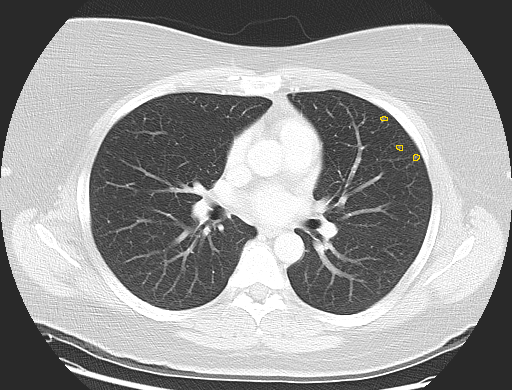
CT of the chest with intravenous contrast, transverse slice, lung window.
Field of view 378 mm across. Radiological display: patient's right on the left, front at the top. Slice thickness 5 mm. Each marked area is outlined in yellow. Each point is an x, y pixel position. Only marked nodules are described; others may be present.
There are three pulmonary nodules on this slice. (1) 4 by 2 mm lung nodule in the mid zone of the left lung, anterior, peripheral, at (383, 118). (2) Lung nodule, 4 mm, in the left mid lung, anterior, subpleural, at (399, 147). (3) 4 mm lung nodule in the mid zone of the left lung, at (416, 157).